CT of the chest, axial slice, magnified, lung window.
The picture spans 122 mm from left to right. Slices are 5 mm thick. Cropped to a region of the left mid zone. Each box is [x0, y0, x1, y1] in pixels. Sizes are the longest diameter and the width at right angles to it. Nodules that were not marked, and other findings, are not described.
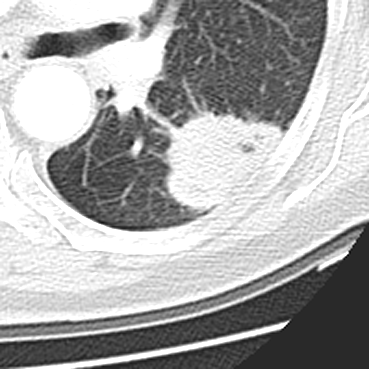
On this image: This slice shows a solid mass of about 4.3 x 2.8 cm in the left mid lung, abutting the pleura. It is of uniform soft-tissue density and hides the vessels within it. It lies within [165, 113, 281, 209].
Impression: Mid zone of the left lung: solid mass, 4.3 cm.